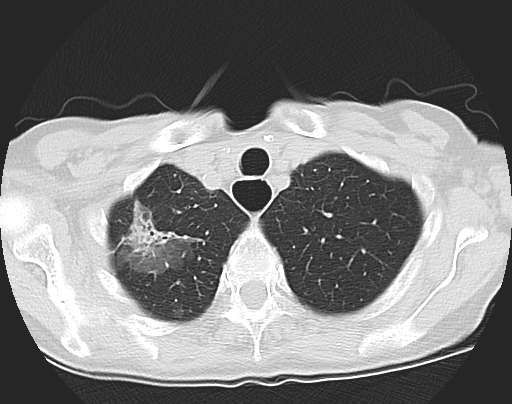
Chest CT, whole-chest slice followed by magnified views.
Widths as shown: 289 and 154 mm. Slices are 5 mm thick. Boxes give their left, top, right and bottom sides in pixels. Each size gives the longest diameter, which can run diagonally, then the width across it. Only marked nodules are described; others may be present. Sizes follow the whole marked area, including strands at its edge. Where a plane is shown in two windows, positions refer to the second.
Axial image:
Irregular mass in the right upper lobe, about 48 x 43 mm. Position: left=118, top=199, right=199, bottom=272.
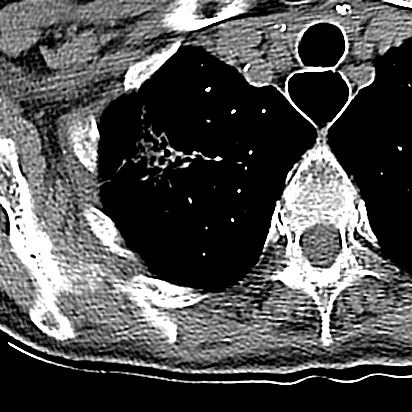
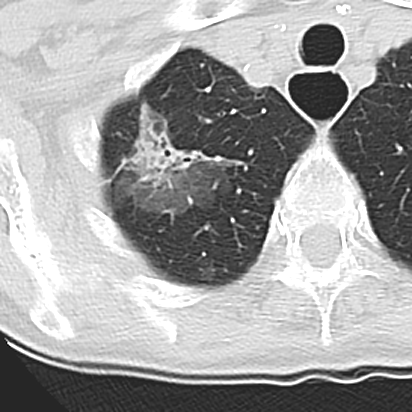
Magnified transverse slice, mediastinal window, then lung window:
A mass is seen in the right upper lobe; it measures about 48 x 43 mm on this slice. It contains a lucency, either an air bronchogram or cavitation. Its bounding box is left=116, top=101, right=239, bottom=212.
Summary: Mass in the right upper lobe, up to 48 mm on these images.